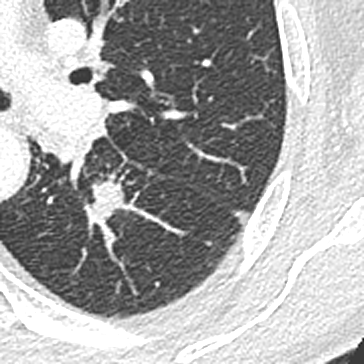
CT of the lungs, six enlarged axial slices from top to bottom, lung window (level -600, width 1600 HU).
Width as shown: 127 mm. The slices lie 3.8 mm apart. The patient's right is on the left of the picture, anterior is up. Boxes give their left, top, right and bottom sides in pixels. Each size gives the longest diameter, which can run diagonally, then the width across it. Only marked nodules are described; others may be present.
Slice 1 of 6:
There is a solid nodule in the lung, measuring about 14 x 12 mm. It is larger on the slices below. Location on the image: left=93, top=182, right=126, bottom=217.
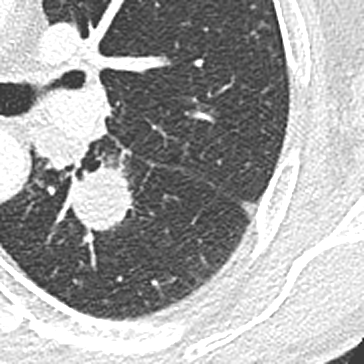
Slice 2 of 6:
About 24 x 22 mm here. It is of uniform soft-tissue density and hides the vessels within it. Location on the image: left=69, top=170, right=132, bottom=232.
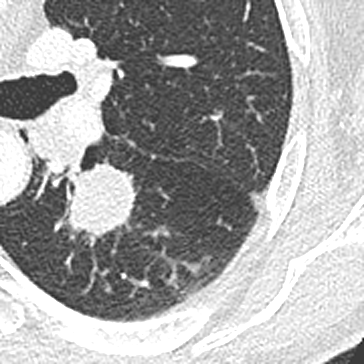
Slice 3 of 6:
About 26 x 23 mm here. It lies within left=73, top=166, right=132, bottom=238.
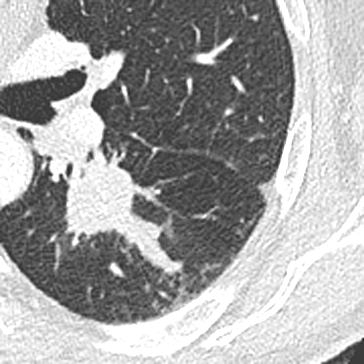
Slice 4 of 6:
The nodule measures about 29 x 25 mm here. Location on the image: left=69, top=162, right=134, bottom=234.
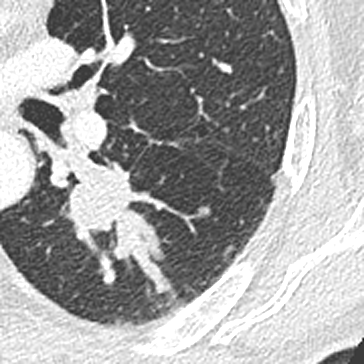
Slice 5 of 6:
About 27 x 19 mm here. It lies within left=71, top=166, right=130, bottom=236.
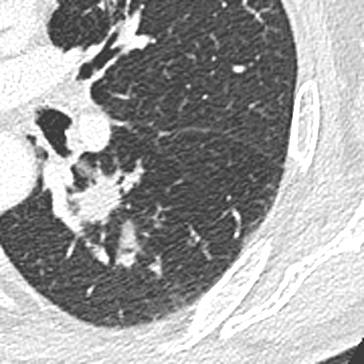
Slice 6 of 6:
At this level it is about 26 x 13 mm. Its bounding box is left=73, top=173, right=141, bottom=221.
Summary: Solid nodule in the lung. It has a volume of about 7.5 mL and a craniocaudal extent of 24 mm.